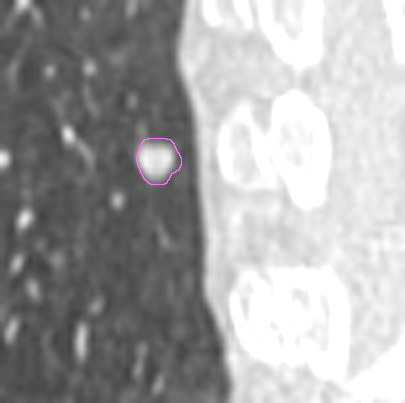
Chest CT, magnified coronal reformat, lung window.
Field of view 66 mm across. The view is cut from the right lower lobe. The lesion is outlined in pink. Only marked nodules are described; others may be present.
- Findings: Rounded nodule in the right lower lobe, about 7 mm.
- Impression: Right lower lobe: nodule, 7 mm.